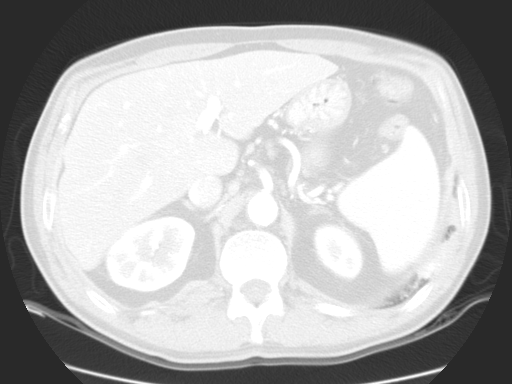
Chest CT, contrast-enhanced, transverse slice, lung window (level -550, width 1400 HU).
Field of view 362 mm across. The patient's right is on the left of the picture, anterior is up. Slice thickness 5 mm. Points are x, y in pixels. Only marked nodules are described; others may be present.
FINDINGS: Two lesions are seen on this slice. (1) 35 by 14 mm solid lesion in the left lower lobe, at (426, 268). (2) Elongated opacity, 27 by 8 mm, in the left lower lobe, at (453, 218).
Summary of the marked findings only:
Multiple pulmonary lesions in the left lung, up to 35 mm here.